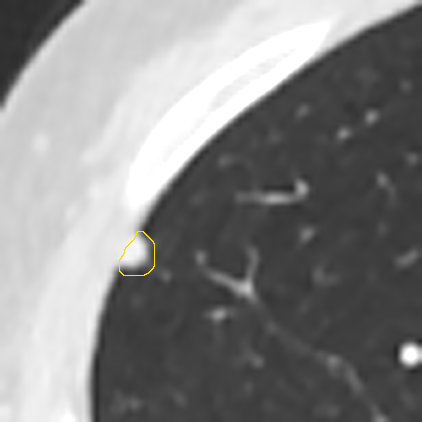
CT of the chest, targeted axial image, lung window (level -550, width 1400 HU).
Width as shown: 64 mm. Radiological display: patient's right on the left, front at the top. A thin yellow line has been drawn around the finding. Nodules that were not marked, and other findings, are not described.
Description: A nodule is seen in the lung, in contact with the chest wall pleura; it measures about 7 x 5 mm on this slice.